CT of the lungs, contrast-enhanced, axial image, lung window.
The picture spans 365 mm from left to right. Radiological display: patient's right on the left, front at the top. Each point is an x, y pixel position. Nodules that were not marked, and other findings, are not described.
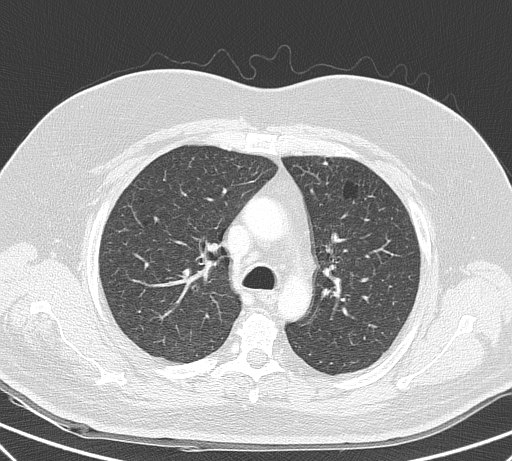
Description: Nodule in the left upper lung, anterior, about 4 mm. Position: (325, 163).